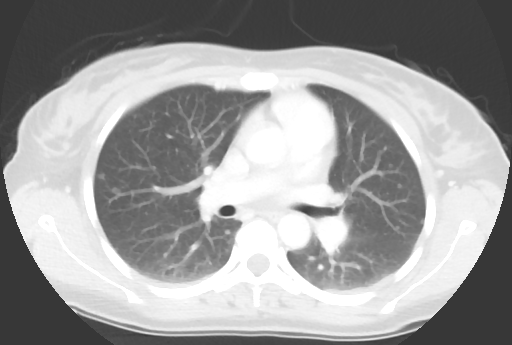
Thoracic CT with intravenous contrast, axial slice through the mid lungs, lung window settings.
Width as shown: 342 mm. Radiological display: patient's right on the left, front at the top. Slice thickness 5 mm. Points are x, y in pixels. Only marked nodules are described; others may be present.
This slice shows five pulmonary nodules. (1) Nodule, 0.6 x 0.5 cm, in the right mid zone, at (102, 176). (2) 0.6 x 0.4 cm nodule in the right mid lung, at (115, 191). (3) 0.4 x 0.4 cm nodule in the right mid lung, posterior, at (228, 232). (4) 0.4 x 0.4 cm nodule in the mid zone of the left lung, close to the pleura, at (392, 166). (5) Nodule, 0.4 x 0.3 cm, in the left mid zone, at (400, 186).